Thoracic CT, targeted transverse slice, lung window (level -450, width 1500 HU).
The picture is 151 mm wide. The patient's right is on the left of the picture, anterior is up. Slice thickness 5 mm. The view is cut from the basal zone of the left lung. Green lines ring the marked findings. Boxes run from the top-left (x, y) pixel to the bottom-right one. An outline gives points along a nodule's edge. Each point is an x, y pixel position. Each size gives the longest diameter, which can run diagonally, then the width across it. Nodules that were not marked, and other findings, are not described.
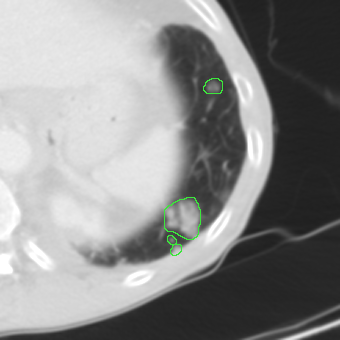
Description: There are four pulmonary nodules on this slice. (1) Pulmonary nodule, 4 x 2 mm, in the left lung, peripheral, at (171, 239). (2) 4 mm pulmonary nodule in the left lung, in contact with the chest wall pleura, within (172, 246) to (179, 253). (3) 18 x 17 mm pulmonary nodule in the basal zone of the left lung, outline 187,199 174,204 166,210 166,227 187,237 192,237 196,233 198,210 193,199. (4) Pulmonary nodule, 8 x 6 mm, in the left lung, outline 205,87 207,91 219,91 220,82 212,80.
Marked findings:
Multiple pulmonary nodules, up to 18 mm here.